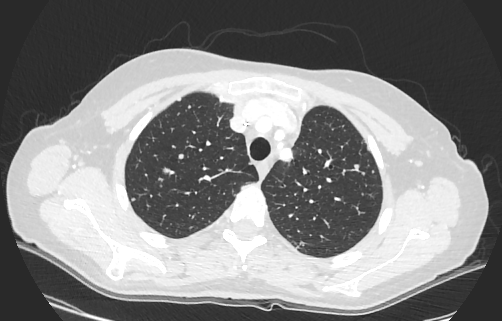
CT of the lungs, axial image at the level of the upper lung zones, lung window settings.
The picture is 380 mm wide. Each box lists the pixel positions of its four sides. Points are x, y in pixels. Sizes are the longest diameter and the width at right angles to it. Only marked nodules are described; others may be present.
FINDINGS: Six nodules are seen on this slice. (1) 0.4 x 0.3 cm lung nodule in the upper zone of the right lung, posteriorly, against the costal pleura, at (133, 199). (2) Lung nodule, 0.3 x 0.3 cm, in the right upper zone, at (159, 179). (3) 0.6 x 0.4 cm lung nodule in the right upper zone, surrounded by aerated lung, within left=163, top=168, right=171, bottom=173. (4) 0.4 x 0.2 cm lung nodule in the right upper zone, anterior, at (179, 100). (5) Lung nodule, 0.6 x 0.5 cm, in the upper zone of the right lung, away from the chest wall, at (181, 156). (6) 0.5 x 0.4 cm lung nodule in the upper zone of the left lung, within left=354, top=164, right=360, bottom=169.
Summary: Multiple pulmonary nodules in both lungs, up to 0.6 cm here.